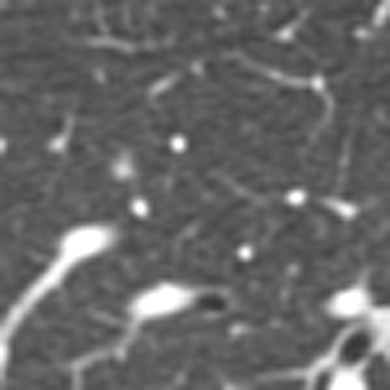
Thoracic CT, enlarged axial slice, lung window.
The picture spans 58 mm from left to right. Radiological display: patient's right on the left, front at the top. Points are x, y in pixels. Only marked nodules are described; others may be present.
On this image: There is a nodule in the lung, measuring about 3 mm. Location on the image: (127, 174).